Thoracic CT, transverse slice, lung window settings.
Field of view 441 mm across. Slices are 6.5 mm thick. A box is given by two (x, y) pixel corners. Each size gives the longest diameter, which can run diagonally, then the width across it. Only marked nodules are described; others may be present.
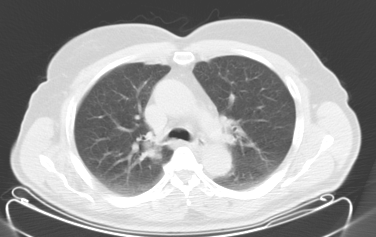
Solid mass in the right upper lobe, about 29 x 19 mm. Location on the image: (142, 141)-(162, 160).